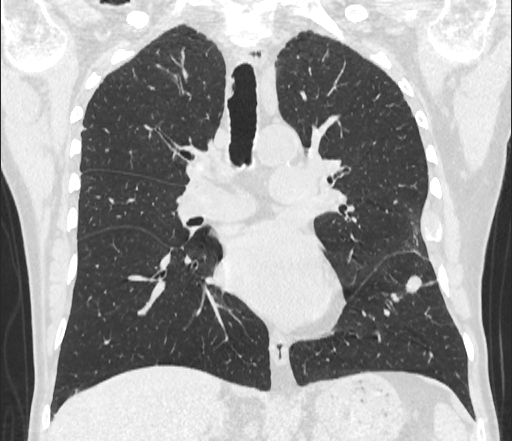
CT of the chest without contrast, coronal reconstruction, lung window settings.
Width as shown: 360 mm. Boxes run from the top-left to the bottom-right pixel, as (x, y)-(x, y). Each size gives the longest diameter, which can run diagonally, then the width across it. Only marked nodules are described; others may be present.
On this image: This plane shows a solid nodule of about 13 by 11 mm in the lower zone of the left lung. It lies within (406, 276)-(421, 292).
IMPRESSION: Solid nodule in the left lower lung, 13 mm.